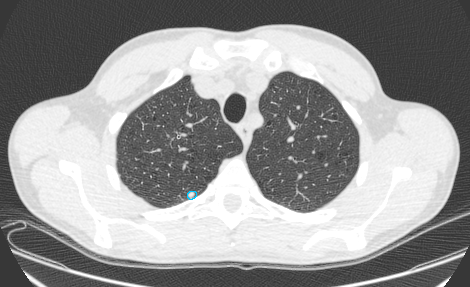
CT of the lungs, transverse slice, lung window.
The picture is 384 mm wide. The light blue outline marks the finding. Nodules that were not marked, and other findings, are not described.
This slice shows a solid pulmonary nodule of about 7 by 5 mm in the right lung, posteriorly. It is of uniform soft-tissue density and hides the vessels within it.